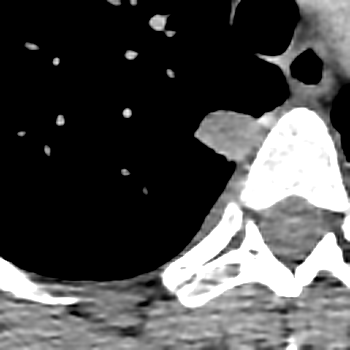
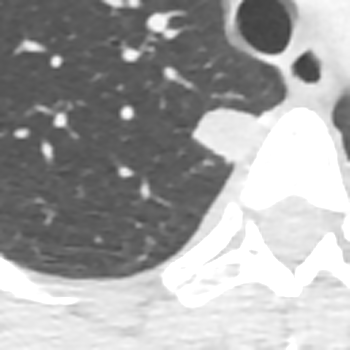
Thoracic CT, one nodule in several planes.
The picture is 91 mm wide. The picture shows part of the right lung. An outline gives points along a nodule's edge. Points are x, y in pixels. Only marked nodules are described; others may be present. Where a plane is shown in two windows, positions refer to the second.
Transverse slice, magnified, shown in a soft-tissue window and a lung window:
Solid nodule in the right lung, about 22 by 16 mm. It is dense throughout, with no ground-glass part. It is of soft-tissue attenuation, about 60 HU. Its outline runs through 190,136 195,142 218,151 231,164 237,164 270,123 273,113 255,112 249,117 229,109 212,109 196,122.
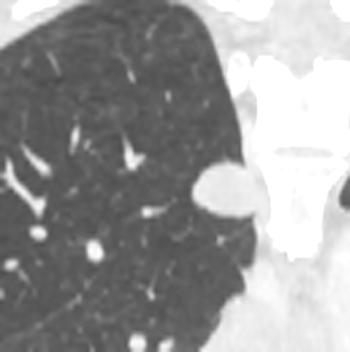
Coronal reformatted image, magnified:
There is a solid nodule in the right lung, measuring about 19 by 14 mm. Its edge follows 191,189 191,196 205,211 214,211 219,216 255,216 261,202 259,190 241,164 216,164 200,174.
Summary: Solid nodule in the right lung. It measures 22 by 16 mm on its widest slice and 14 mm from top to bottom, volume about 1.7 mL.